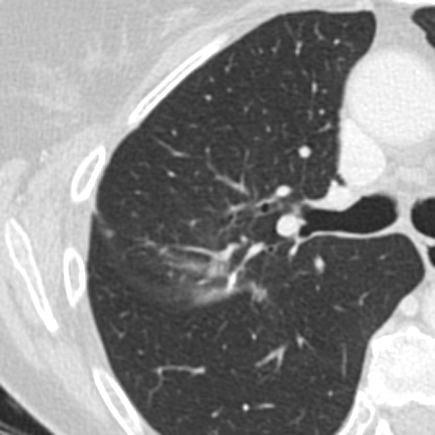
CT of the lungs, magnified axial slice, lung window.
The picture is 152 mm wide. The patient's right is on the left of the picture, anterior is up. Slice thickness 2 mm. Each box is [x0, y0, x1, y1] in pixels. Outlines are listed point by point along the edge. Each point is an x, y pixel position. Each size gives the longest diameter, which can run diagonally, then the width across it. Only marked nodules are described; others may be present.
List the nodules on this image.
There are three pulmonary nodules on this slice. (1) Nodule, 0.4 x 0.3 cm, subpleural, within [104, 229, 115, 237]. (2) Solid nodule, 0.9 x 0.7 cm, within [208, 261, 228, 279]. (3) Solid nodule, 0.9 x 0.5 cm, outline 250,280 249,289 258,300 264,302 267,299 267,292 257,288.